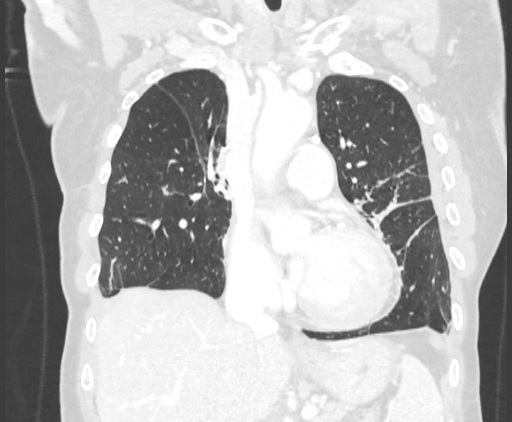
Chest CT with intravenous contrast, coronal reconstruction, lung window.
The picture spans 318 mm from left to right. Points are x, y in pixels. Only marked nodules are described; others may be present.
FINDINGS: A nodule is seen in the mid zone of the right lung; it measures about 5 mm on this plane. Location on the image: (165, 189).
Impression: Nodule in the right mid lung, mean diameter 5 mm.